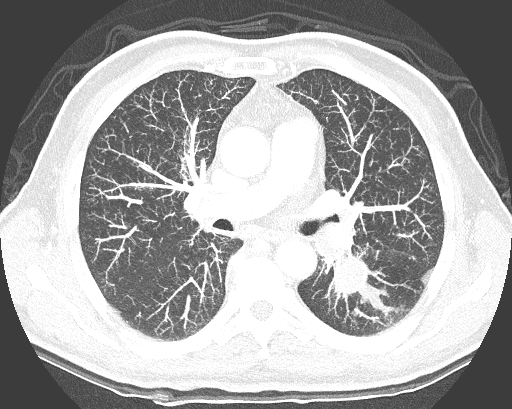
Chest CT, axial maximum intensity projection, 10 mm slab, lung window settings.
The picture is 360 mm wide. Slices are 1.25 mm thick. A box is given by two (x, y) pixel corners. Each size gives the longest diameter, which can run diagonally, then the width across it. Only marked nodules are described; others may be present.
On this image: A solid pulmonary nodule is seen in the mid zone of the left lung, posterior; it measures about 3.0 x 2.8 cm on this projection. Location on the image: (334, 256)-(368, 295).
Conclusion: Left mid lung: solid pulmonary nodule, 3.0 cm.